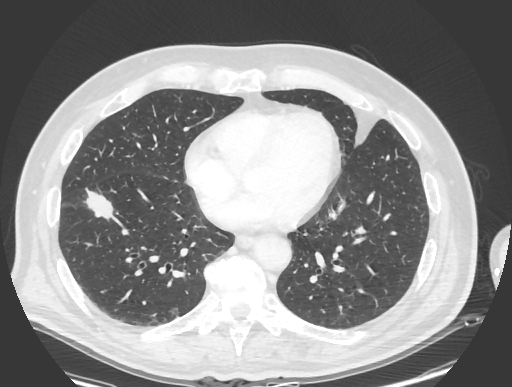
CT of the chest, contrast-enhanced, series of five axial images, cranial to caudal, lung window.
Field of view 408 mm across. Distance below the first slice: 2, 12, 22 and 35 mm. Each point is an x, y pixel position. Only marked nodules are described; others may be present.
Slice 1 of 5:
Mass in the right lung, close to the pleura, about 32 x 17 mm. Position: (99, 204).
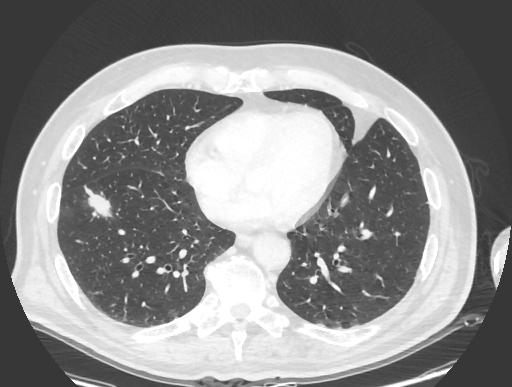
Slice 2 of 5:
A nodule is seen in the right lung; it measures about 25 x 13 mm on this slice. Position: (100, 204).
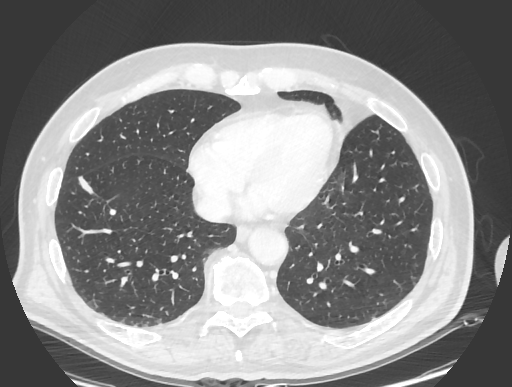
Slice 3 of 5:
There is a solid nodule in the right lung, surrounded by aerated lung, measuring about 6 mm. It is dense throughout, with no ground-glass part. Position: (113, 212).
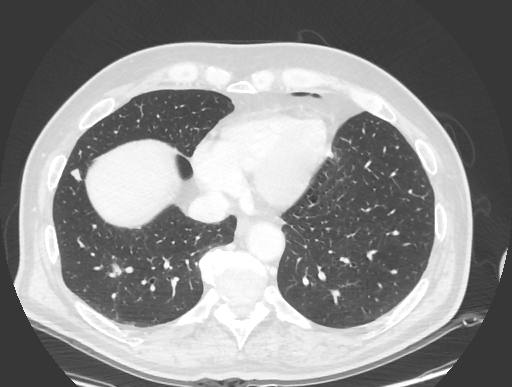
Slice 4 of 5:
This slice shows a solid nodule of about 12 x 7 mm in the right lung, posterior. Position: (116, 269).
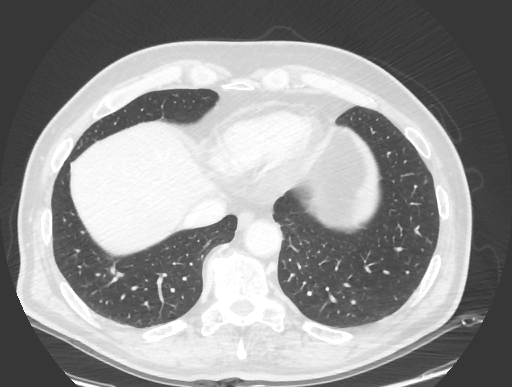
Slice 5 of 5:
This slice shows a nodule of about 6 mm in the right lung, posteriorly, surrounded by aerated lung. Position: (120, 275).
Conclusion: Multiple pulmonary lesions in the right lung.